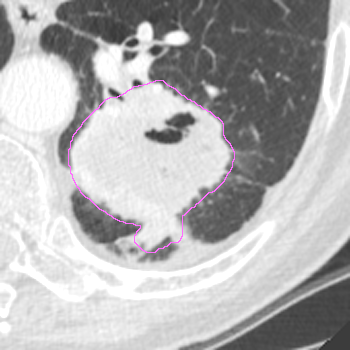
Chest CT, magnified axial slice, lung window settings.
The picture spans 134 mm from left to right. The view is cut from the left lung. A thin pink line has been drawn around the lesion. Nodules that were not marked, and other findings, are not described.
FINDINGS: Cavitating mass in the left lung, about 65 x 62 mm. It contains an air-filled cavity.
Conclusion: Cavitating mass in the left lung, 65 mm.